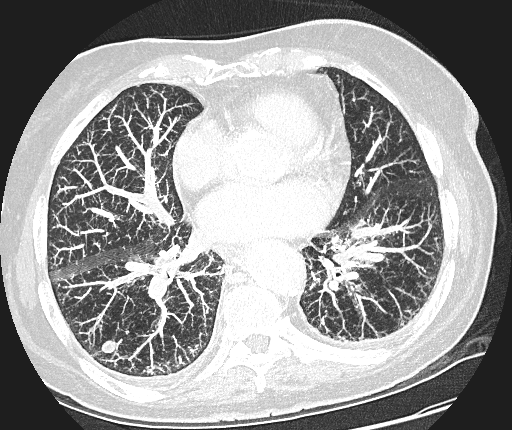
CT of the chest with intravenous contrast, axial maximum intensity projection, 10 mm slab, lung window.
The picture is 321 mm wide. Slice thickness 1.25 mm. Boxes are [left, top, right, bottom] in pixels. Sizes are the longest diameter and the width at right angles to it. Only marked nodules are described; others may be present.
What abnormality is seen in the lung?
There is a solid pulmonary nodule in the right lung, posterior, measuring about 11 x 9 mm.
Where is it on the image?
Its bounding box is [102, 340, 116, 353].